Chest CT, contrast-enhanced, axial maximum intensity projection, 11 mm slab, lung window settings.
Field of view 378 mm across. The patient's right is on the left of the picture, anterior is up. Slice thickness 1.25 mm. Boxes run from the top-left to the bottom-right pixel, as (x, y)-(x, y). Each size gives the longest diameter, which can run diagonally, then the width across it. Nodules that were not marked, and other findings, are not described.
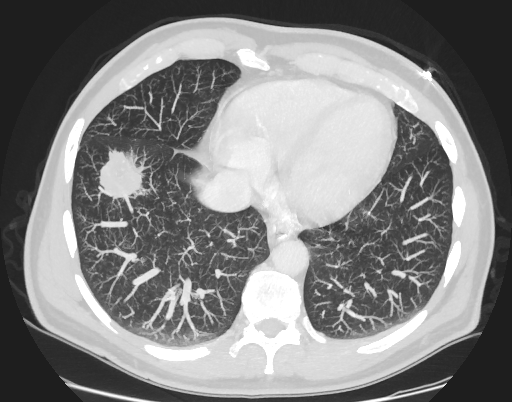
A solid lung mass is seen in the right lower lung; it measures about 44 by 38 mm on this projection. Position: (99, 147)-(147, 203).